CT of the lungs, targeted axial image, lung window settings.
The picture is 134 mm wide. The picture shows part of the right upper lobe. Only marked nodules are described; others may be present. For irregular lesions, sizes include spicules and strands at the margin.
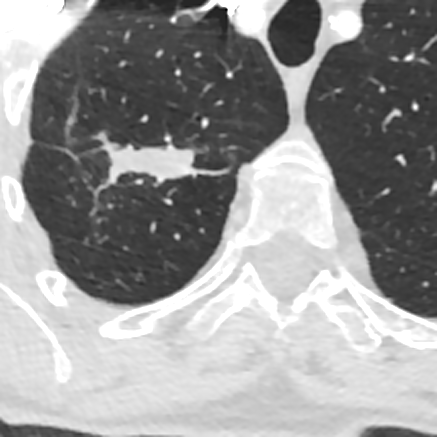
Findings: A solid mass is seen in the right upper lobe; it measures about 3.2 x 1.6 cm on this slice.